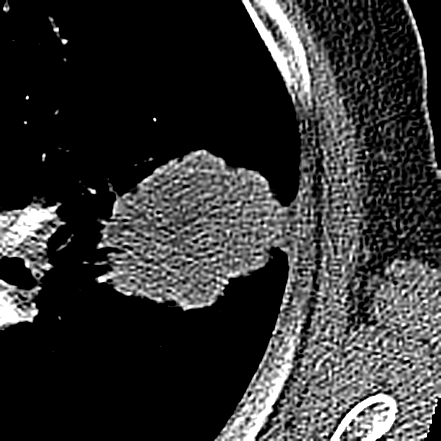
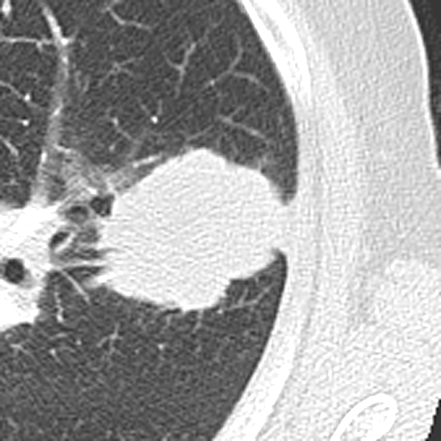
CT of the lungs, enlarged axial image, shown in a soft-tissue window and a lung window.
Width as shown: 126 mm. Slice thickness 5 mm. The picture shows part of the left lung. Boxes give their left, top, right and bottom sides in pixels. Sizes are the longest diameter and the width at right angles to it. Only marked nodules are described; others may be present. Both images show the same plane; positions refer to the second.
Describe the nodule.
A solid mass is seen in the left lung; it measures about 57 x 43 mm on this slice.
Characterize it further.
It is of soft-tissue attenuation, about 10 HU.
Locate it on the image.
Location on the image: left=97, top=151, right=283, bottom=310.